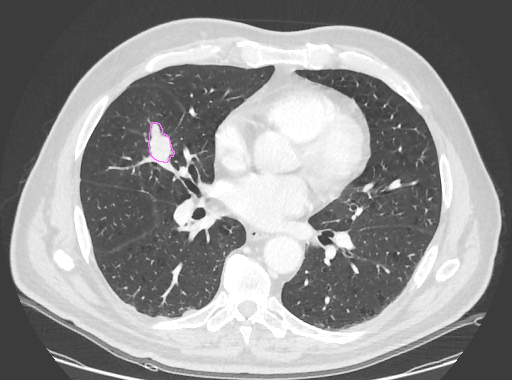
CT of the chest, transverse slice, lung window settings.
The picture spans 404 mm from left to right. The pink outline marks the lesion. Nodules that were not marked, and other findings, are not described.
This slice shows a solid mass of about 32 x 17 mm in the right lung.